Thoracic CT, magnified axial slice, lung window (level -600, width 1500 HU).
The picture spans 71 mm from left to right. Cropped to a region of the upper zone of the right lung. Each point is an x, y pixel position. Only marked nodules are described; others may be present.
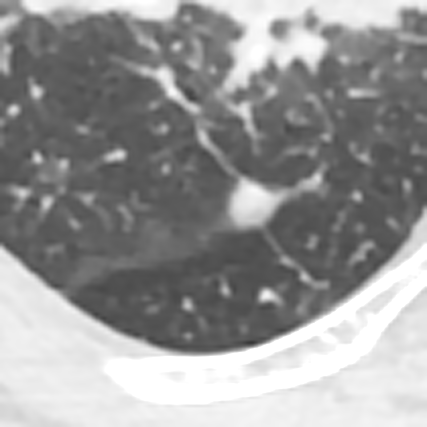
A solid lung nodule is seen in the upper zone of the right lung, away from the chest wall; it measures about 0.8 x 0.8 cm on this slice. It lies at (252, 206).